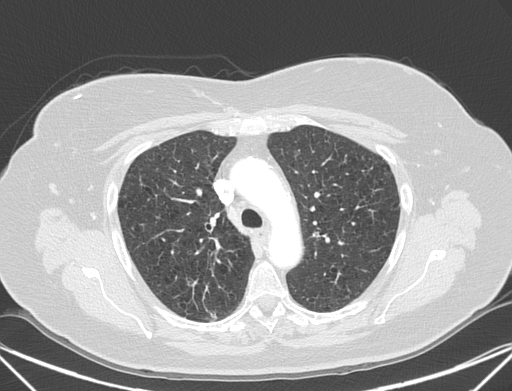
CT of the chest, axial image, lung window (level -600, width 1600 HU).
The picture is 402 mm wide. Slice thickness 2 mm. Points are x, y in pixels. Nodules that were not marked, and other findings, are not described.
- Findings: A solid lung nodule is seen in the right upper lung, posteriorly; it measures about 7 mm on this slice. This slice passes near its lower edge.
- Position: (214, 317).